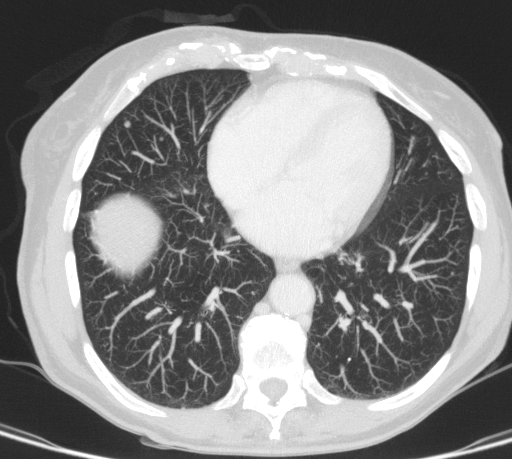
Thoracic CT, contrast-enhanced, 9 mm axial MIP, lung window settings.
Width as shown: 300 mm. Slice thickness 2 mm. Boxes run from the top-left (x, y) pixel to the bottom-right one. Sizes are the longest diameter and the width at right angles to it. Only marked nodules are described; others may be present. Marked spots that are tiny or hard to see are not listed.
{"findings": "A nodule is seen in the right lower lung, anterior; it measures about 0.5 x 0.4 cm on this projection.", "position": "(124, 121) to (130, 129)."}